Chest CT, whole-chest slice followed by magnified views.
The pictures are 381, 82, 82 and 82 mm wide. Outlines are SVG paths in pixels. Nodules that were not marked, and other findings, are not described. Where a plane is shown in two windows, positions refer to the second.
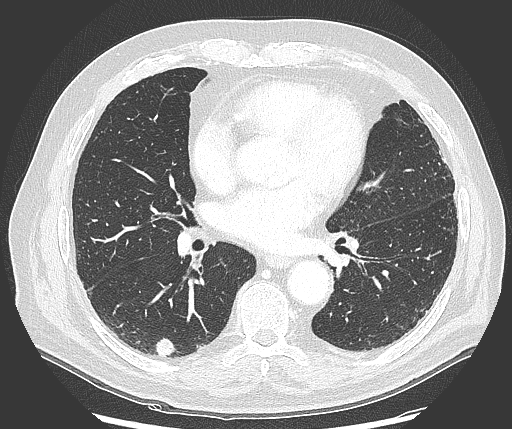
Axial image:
This slice shows a solid nodule of about 1.5 x 1.5 cm in the right mid lung, posteriorly, in contact with the chest wall pleura. Its outline runs through M165 338L159 341L156 346L157 352L161 357L168 356L175 351L174 345L168 339Z.
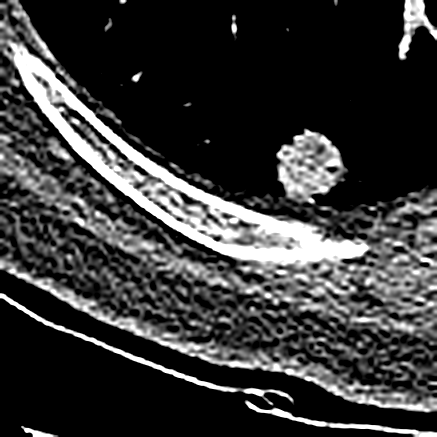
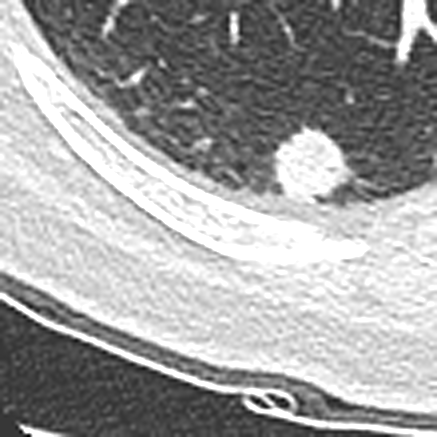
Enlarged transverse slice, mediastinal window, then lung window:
A solid nodule is seen in the lung, abutting the pleura; it measures about 1.5 x 1.5 cm on this slice. It is of uniform soft-tissue density and hides the vessels within it. It is of soft-tissue attenuation, about 90 HU. Its outline runs through M310 127L288 139L274 162L283 193L298 206L324 201L353 177L348 156L324 132Z.
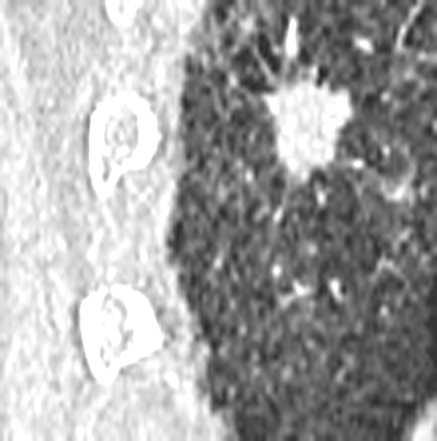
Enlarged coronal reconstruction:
Solid nodule in the lung, about 1.8 x 1.7 cm. Its outline runs through M273 94L274 146L279 158L289 166H330L352 116L351 95L336 93L317 80H302L291 93Z.
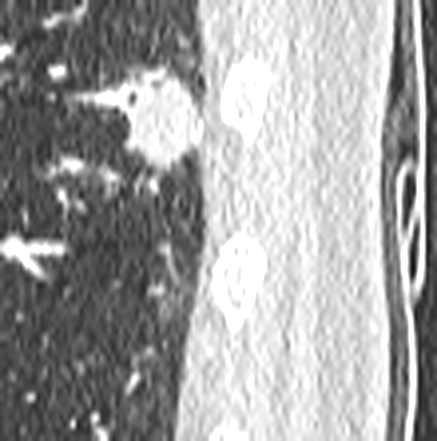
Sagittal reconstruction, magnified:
This plane shows a solid nodule of about 1.7 x 1.5 cm in the lung. Outline: M178 80H163L148 93L138 94L128 110L130 144L150 166H175L205 129L198 103Z.
Summary: Solid nodule in the right mid zone. It is 1.5 x 1.5 cm at its widest and spans 16 mm craniocaudally.